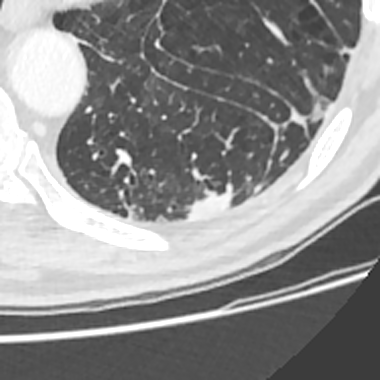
CT of the lungs, targeted transverse slice, lung window (level -600, width 1600 HU).
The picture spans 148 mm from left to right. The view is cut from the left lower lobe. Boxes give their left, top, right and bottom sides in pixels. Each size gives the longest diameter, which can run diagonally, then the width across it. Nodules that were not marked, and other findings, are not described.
- Findings: A solid lesion is seen in the left lower lobe; it measures about 20 by 9 mm on this slice.
- Position: left=189, top=190, right=231, bottom=220.